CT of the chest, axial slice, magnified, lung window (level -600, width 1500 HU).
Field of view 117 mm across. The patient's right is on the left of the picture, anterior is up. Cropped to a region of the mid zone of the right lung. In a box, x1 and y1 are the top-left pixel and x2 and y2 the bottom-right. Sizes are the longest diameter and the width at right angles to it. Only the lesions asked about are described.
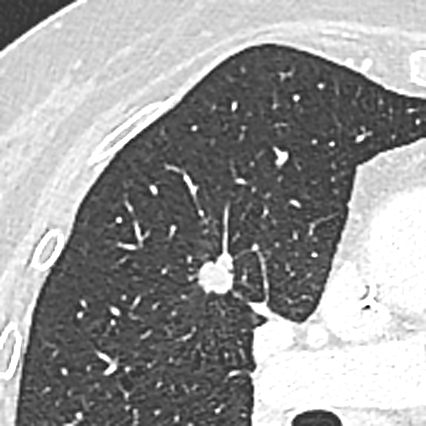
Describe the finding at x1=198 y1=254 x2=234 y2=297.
Solid lung nodule in the right mid lung, surrounded by aerated lung, about 1.3 x 1.1 cm.